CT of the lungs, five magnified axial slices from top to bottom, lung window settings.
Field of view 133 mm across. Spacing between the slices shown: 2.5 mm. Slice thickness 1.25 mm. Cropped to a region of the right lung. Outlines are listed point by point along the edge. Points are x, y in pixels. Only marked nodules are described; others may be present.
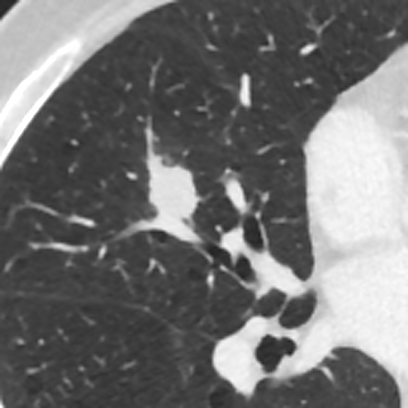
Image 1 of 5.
Solid nodule in the right lung, away from the chest wall, about 26 by 16 mm. It is dense throughout, with no ground-glass part. Outline: (150, 151) (147, 161) (150, 171) (150, 199) (156, 202) (161, 212) (171, 217) (191, 219) (203, 202) (197, 194) (194, 176) (182, 167) (168, 167) (162, 157).
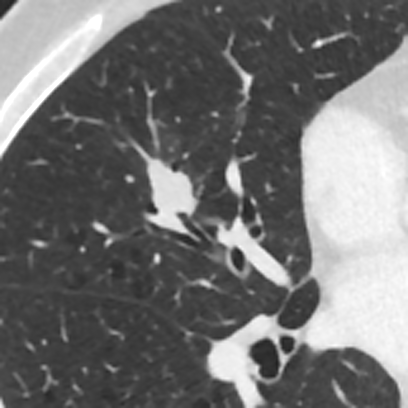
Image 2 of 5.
At this level it is about 23 by 15 mm. Its outline runs through (151, 161) (147, 170) (152, 201) (157, 211) (193, 217) (199, 206) (199, 198) (192, 189) (189, 176) (185, 172) (173, 172) (158, 160).
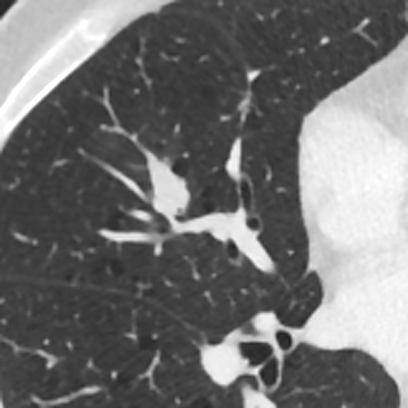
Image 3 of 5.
The nodule measures about 23 by 13 mm here. Outline: (149, 152) (150, 174) (157, 191) (157, 208) (168, 214) (184, 214) (192, 202) (186, 180) (172, 169) (168, 160) (159, 160).
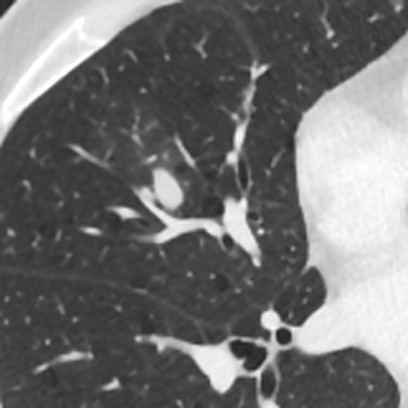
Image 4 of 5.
About 15 by 12 mm here. It is larger on the slices above. Outline: (161, 167) (155, 171) (155, 187) (152, 190) (145, 188) (145, 194) (165, 209) (176, 209) (184, 201) (184, 194) (169, 171).
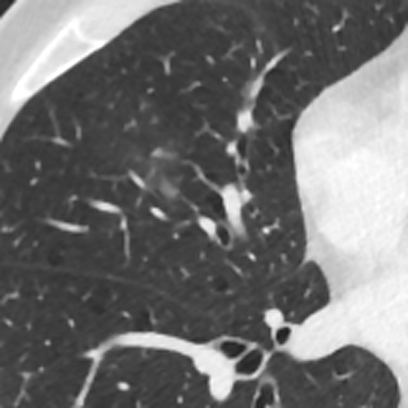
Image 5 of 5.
It measures about 8 by 5 mm on this slice. This slice passes near its lower edge. Outline: (163, 178) (163, 192) (176, 199) (180, 192).
Summary: Solid nodule in the right lung, up to 26 mm on these images.